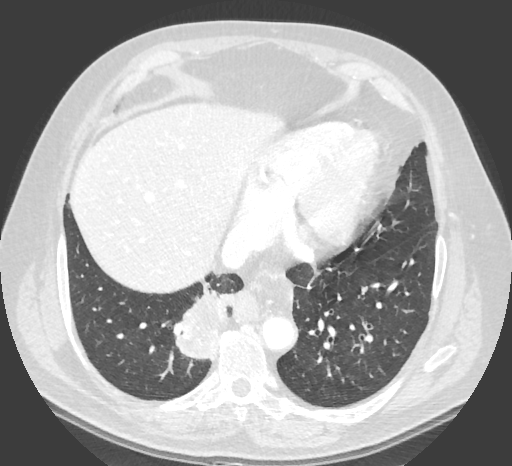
CT of the lungs, whole-chest slice followed by magnified views.
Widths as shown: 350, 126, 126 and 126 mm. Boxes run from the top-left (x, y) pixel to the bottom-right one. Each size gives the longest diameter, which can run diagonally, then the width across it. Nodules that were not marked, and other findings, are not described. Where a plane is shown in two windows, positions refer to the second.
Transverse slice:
Solid mass in the lower zone of the right lung, about 54 x 37 mm. Location on the image: (176, 283) to (234, 359).
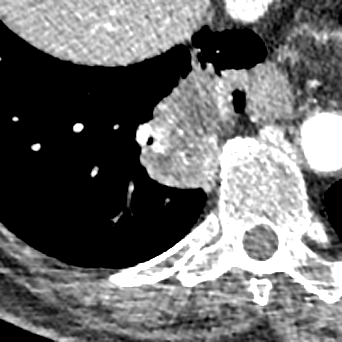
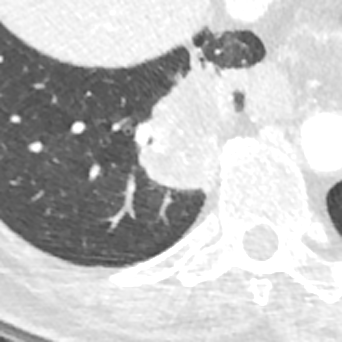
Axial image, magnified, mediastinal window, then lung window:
It measures about 54 x 37 mm on this slice. It is of uniform soft-tissue density and hides the vessels within it. On the soft-tissue window it remains visible, about 100 HU. Location on the image: (140, 48) to (248, 190).
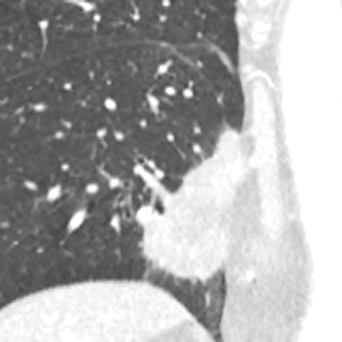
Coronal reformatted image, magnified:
It measures about 59 x 33 mm on this plane. Location on the image: (146, 130) to (249, 279).
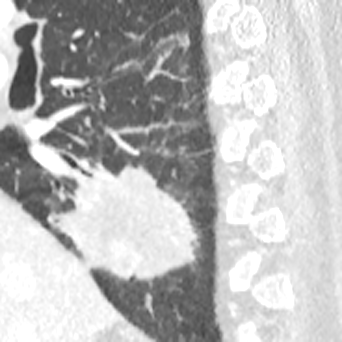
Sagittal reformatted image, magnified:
About 50 x 40 mm here. Its bounding box is (66, 168) to (195, 279).
Summary: Solid mass in the right lower lung. It measures 54 x 37 mm on its widest slice and 55 mm from top to bottom, volume about 35 mL. A lung mass over 3 cm is treated as cancer until proven otherwise and usually needs PET/CT and tissue sampling.